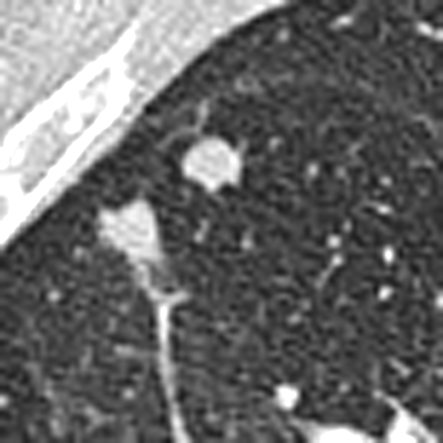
CT of the chest, magnified transverse slice, lung window settings.
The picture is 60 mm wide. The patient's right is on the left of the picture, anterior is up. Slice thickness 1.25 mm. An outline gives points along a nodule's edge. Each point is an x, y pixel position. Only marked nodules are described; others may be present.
{"findings": "There is a solid nodule in the lung, subpleural, measuring about 0.8 x 0.6 cm.", "appearance": "It is dense throughout, with no ground-glass part.", "position": "Its outline runs through (226, 144) (211, 144) (192, 161) (197, 182) (218, 189) (238, 178) (244, 162)."}